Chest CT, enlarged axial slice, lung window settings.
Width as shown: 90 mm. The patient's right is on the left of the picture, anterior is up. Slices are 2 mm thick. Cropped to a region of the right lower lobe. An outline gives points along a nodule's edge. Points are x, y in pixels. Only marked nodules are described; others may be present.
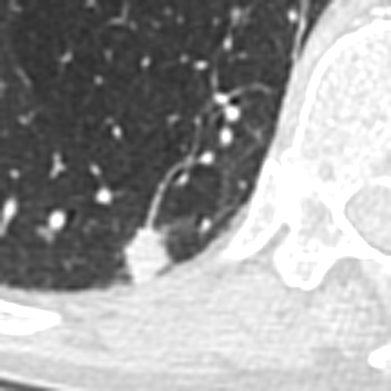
Findings: Solid pulmonary nodule in the right lower lobe, about 1.4 x 1.1 cm. Its outline runs through 156,228 143,228 127,248 127,273 136,285 155,280 172,263 165,240.